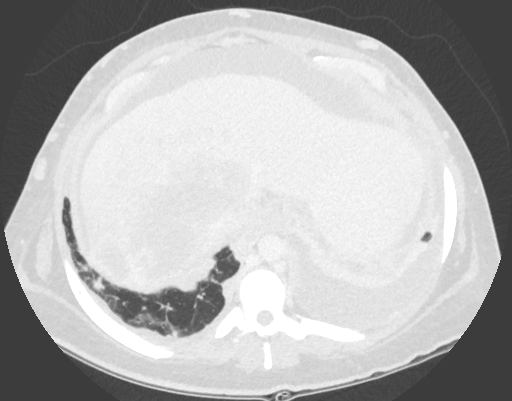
CT of the lungs, contrast-enhanced, axial image, lung window (level -600, width 1600 HU).
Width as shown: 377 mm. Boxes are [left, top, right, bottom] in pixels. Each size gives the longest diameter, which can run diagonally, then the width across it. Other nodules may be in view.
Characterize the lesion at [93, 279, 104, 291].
Nodule in the basal zone of the right lung, about 10 x 10 mm.
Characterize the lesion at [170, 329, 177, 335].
Nodule in the right basal lung, posterior, in contact with the chest wall pleura, about 6 mm.
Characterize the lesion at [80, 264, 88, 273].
Oval nodule in the right basal lung, about 8 x 6 mm.